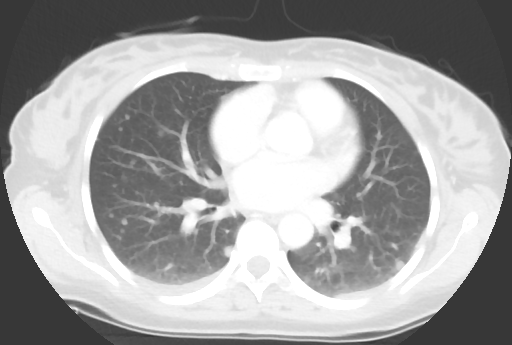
Thoracic CT, contrast-enhanced, series of six axial images, cranial to caudal, lung window settings.
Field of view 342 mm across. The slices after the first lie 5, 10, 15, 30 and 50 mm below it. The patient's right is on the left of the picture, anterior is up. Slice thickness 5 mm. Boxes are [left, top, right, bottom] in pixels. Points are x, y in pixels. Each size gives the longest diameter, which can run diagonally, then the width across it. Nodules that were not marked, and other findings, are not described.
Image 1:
There are ten pulmonary nodules on this slice. (1) 0.5 x 0.3 cm nodule in the right lung, peripheral, at (111, 216). (2) Nodule, 0.3 x 0.3 cm, in the right lung, anterior, peripheral, at (120, 130). (3) Nodule, 0.4 x 0.3 cm, in the right lung, posteriorly, at (123, 230). (4) 0.5 x 0.3 cm nodule in the right lung, posteriorly, within [121, 219, 127, 224]. (5) 0.5 x 0.4 cm nodule in the right lung, anteriorly, close to the pleura, at (127, 117). (6) Nodule, 0.5 x 0.5 cm, in the right lung, within [157, 130, 164, 137]. (7) 0.9 x 0.5 cm nodule in the right lung, posteriorly, within [225, 245, 234, 258]. (8) 0.6 x 0.4 cm nodule in the left lung, posterior, at (353, 248). (9) 0.5 x 0.4 cm nodule in the left lung, anteriorly, within [377, 135, 383, 141]. (10) 0.7 x 0.6 cm nodule in the left lung, posterior, abutting the pleura, within [394, 260, 404, 270].
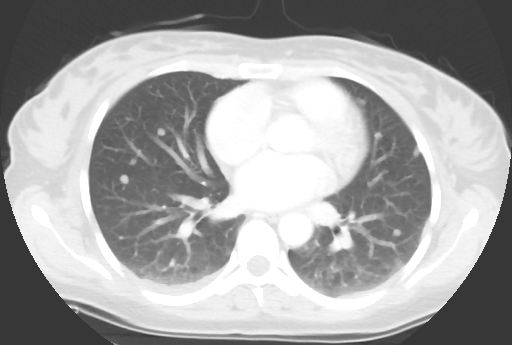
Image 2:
This slice shows seven pulmonary nodules. (1) 0.8 x 0.6 cm nodule in the right lower zone, away from the chest wall, within [121, 173, 128, 185]. (2) 0.5 x 0.4 cm nodule in the right lower lung, away from the chest wall, within [129, 160, 136, 165]. (3) Nodule, 0.6 x 0.6 cm, in the right lung, surrounded by aerated lung, within [157, 128, 165, 136]. (4) Nodule, 0.6 x 0.4 cm, in the left lung, anteriorly, peripheral, within [358, 98, 366, 107]. (5) 0.6 x 0.5 cm nodule in the left lung, anterior, within [374, 133, 382, 140]. (6) 0.6 x 0.5 cm nodule in the left lung, posterior, within [394, 229, 401, 236]. (7) 0.6 x 0.4 cm nodule in the left lung, abutting the pleura, at (417, 151).
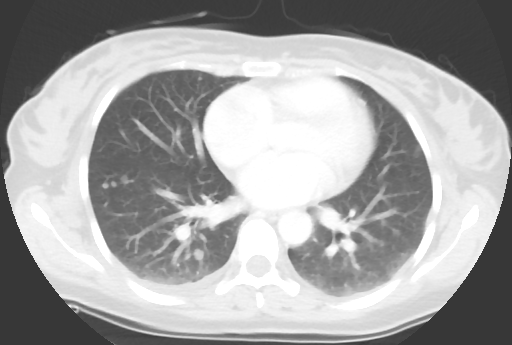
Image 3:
Five nodules are seen on this slice. (1) 0.5 x 0.4 cm nodule in the right lower lung, close to the pleura, within [102, 183, 108, 188]. (2) Nodule, 0.5 x 0.4 cm, in the right lower lung, surrounded by aerated lung, at (114, 184). (3) Nodule, 0.6 x 0.5 cm, in the right lower zone, surrounded by aerated lung, within [122, 175, 130, 183]. (4) Nodule, 0.9 x 0.8 cm, in the right lower lobe, posterior, subpleural, within [193, 249, 204, 261]. (5) 0.3 x 0.3 cm nodule in the right lower zone, anteriorly, close to the pleura, at (200, 78).
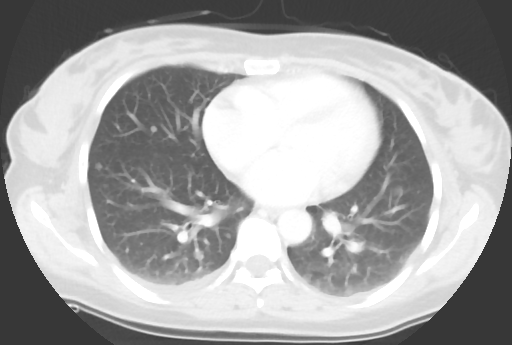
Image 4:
Four nodules are seen on this slice. (1) 0.4 x 0.4 cm nodule in the right lower lung, at (98, 166). (2) 0.6 x 0.4 cm nodule in the lower zone of the right lung, away from the chest wall, at (153, 128). (3) 0.9 x 0.7 cm nodule in the right lower lobe, posteriorly, peripheral, within [194, 249, 203, 260]. (4) Nodule, 0.4 x 0.4 cm, in the lower zone of the right lung, posterior, at (228, 236).
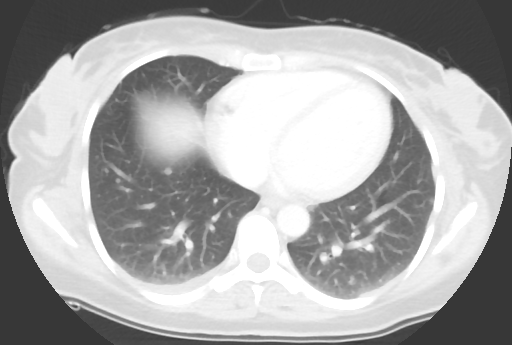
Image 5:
This slice shows three pulmonary nodules. (1) 0.4 x 0.3 cm nodule in the lower zone of the right lung, away from the chest wall, within [116, 179, 122, 182]. (2) 0.6 x 0.5 cm nodule in the right lower zone, within [164, 168, 171, 175]. (3) 0.5 x 0.5 cm nodule in the left lower zone, posteriorly, subpleural, within [349, 277, 356, 284].
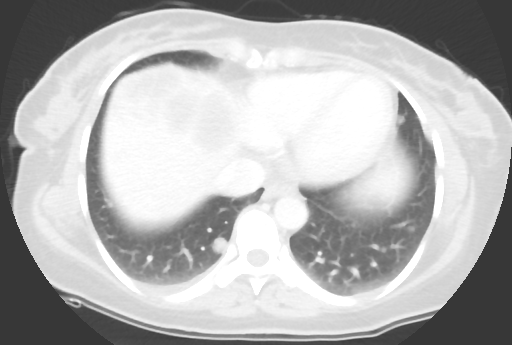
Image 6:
This slice shows five pulmonary nodules. (1) 0.4 x 0.3 cm nodule in the right lower lung, at (109, 204). (2) 1.1 x 1.0 cm solid nodule in the right lower lobe, posteriorly, within [213, 239, 226, 254]. (3) Nodule, 0.5 x 0.4 cm, in the left lower zone, posteriorly, at (384, 250). (4) Nodule, 0.8 x 0.6 cm, in the left lower zone, anteriorly, within [397, 115, 405, 126]. (5) Nodule, 0.6 x 0.5 cm, in the lower zone of the left lung, close to the pleura, within [406, 227, 414, 233].
Conclusion: These slices show multiple nodules in both lungs.